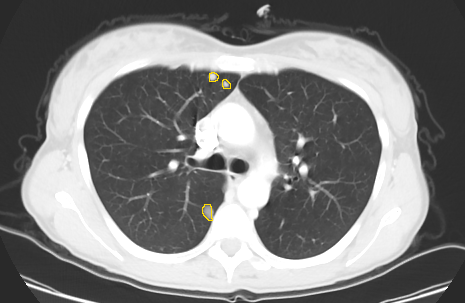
Thoracic CT, axial slice, lung window.
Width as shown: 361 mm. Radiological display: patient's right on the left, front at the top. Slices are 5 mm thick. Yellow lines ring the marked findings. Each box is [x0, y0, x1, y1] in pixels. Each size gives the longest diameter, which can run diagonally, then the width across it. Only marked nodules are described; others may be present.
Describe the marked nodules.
This slice shows three pulmonary nodules. (1) 12 x 7 mm pulmonary nodule in the right lung, posteriorly, within [203, 205, 211, 219]. (2) 6 mm pulmonary nodule in the right lung, anterior, within [210, 73, 217, 80]. (3) Pulmonary nodule, 7 x 5 mm, anteriorly, close to the pleura, within [223, 80, 229, 87].